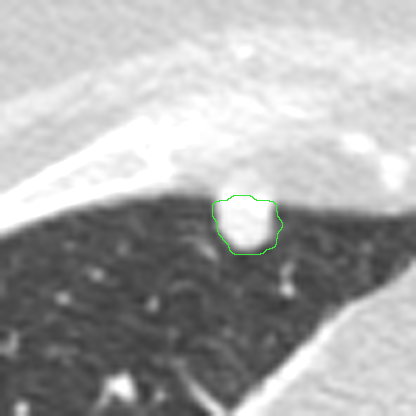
Thoracic CT, axial slice, magnified, lung window.
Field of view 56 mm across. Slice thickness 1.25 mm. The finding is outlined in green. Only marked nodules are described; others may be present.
- Findings: Solid nodule in the lung, against the costal pleura, about 10 by 8 mm.
- Appearance: It is of uniform soft-tissue density and hides the vessels within it.
- Impression: 10 mm solid nodule in the lung.